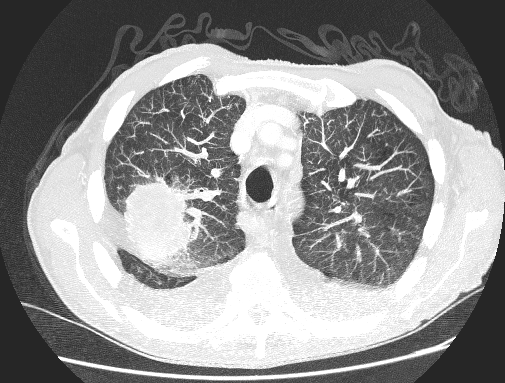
CT of the chest, axial MIP over 10 mm, lung window settings.
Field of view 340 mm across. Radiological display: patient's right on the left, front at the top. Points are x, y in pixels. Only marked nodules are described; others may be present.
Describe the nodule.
This projection shows an irregularly shaped solid mass of about 71 x 58 mm in the right upper lobe.
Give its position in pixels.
It lies at (156, 225).